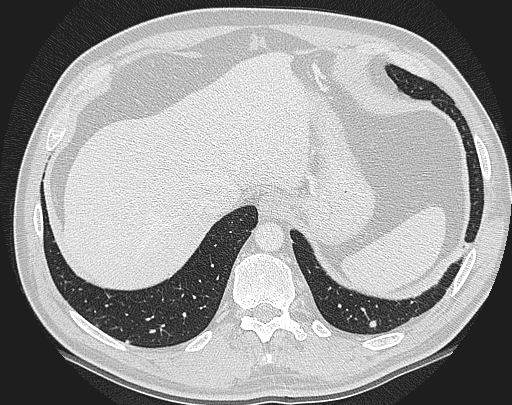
CT of the lungs, contrast-enhanced, an overview slice, then enlarged views.
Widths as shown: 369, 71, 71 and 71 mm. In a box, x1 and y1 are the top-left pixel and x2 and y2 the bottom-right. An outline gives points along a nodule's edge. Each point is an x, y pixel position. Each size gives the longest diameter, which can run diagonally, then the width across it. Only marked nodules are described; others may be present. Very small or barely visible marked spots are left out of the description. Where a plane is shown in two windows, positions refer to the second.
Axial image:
Two nodules are seen on this slice. (1) Nodule, 4 mm, in the right basal lung, posterior, at (127, 342). (2) 6 mm solid nodule in the left basal zone, posterior, subpleural, within x1=369 y1=320 x2=376 y2=327.
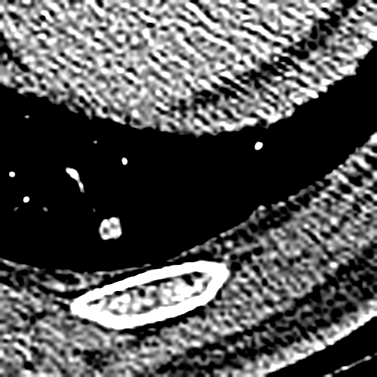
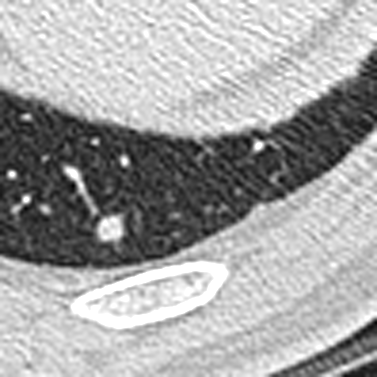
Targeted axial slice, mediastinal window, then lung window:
This slice shows a solid nodule of about 6 mm in the lung, close to the pleura. It is of uniform soft-tissue density and hides the vessels within it. Its outline runs through 106,213 95,224 95,236 102,243 114,243 124,234 125,224.
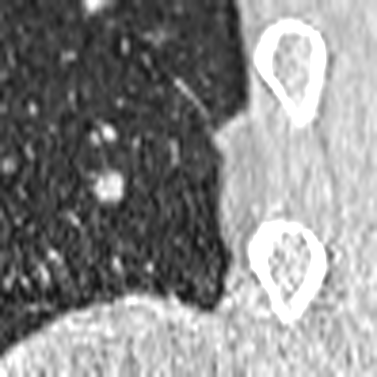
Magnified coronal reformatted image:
Solid nodule in the lung, about 6 mm. Its outline runs through 98,181 102,197 123,196 123,173 109,172.
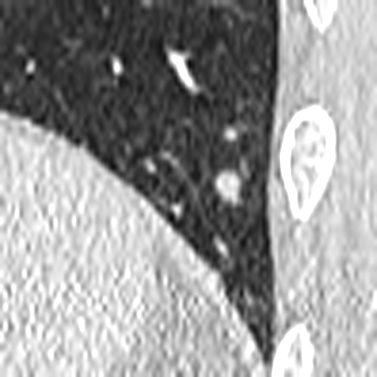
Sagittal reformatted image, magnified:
Solid nodule in the lung, about 6 mm. Its bounding box is x1=218 y1=172 x2=242 y2=197.
Conclusion: Multiple pulmonary nodules in both lungs.